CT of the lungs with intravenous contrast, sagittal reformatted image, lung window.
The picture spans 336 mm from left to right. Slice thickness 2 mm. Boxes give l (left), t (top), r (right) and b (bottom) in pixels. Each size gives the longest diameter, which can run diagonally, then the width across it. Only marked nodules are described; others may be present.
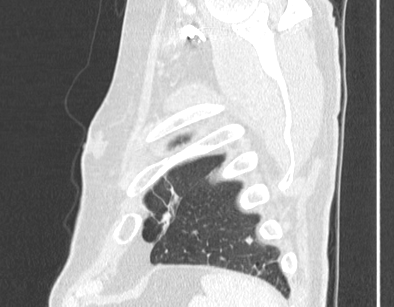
On this image: This plane shows a solid nodule of about 7 mm in the lower lobe. Location on the image: l=246, t=236, r=252, b=244.
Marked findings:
Solid nodule in the lower lobe, 6 mm in average diameter.